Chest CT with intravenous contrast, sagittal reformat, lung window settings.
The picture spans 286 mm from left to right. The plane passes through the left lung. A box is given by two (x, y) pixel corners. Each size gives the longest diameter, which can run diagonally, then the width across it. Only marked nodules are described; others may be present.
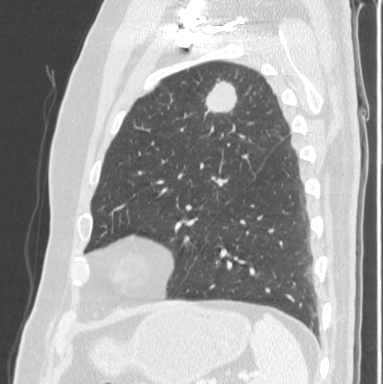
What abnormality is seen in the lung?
Solid lung mass in the upper zone of the left lung, about 25 x 21 mm.
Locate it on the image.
Location on the image: (207, 82)-(235, 112).